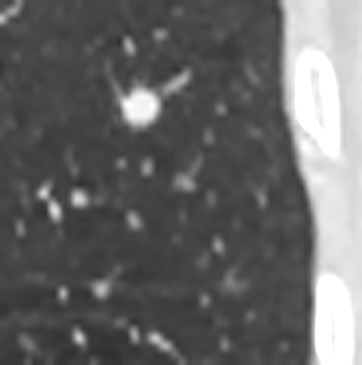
Chest CT, enlarged coronal reconstruction, lung window settings.
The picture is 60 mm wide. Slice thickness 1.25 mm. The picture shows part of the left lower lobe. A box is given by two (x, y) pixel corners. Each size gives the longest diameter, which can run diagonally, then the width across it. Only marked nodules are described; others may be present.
Solid pulmonary nodule in the left lower lobe, about 0.6 x 0.5 cm. It is dense throughout, with no ground-glass part. Location on the image: (129, 91)-(159, 128).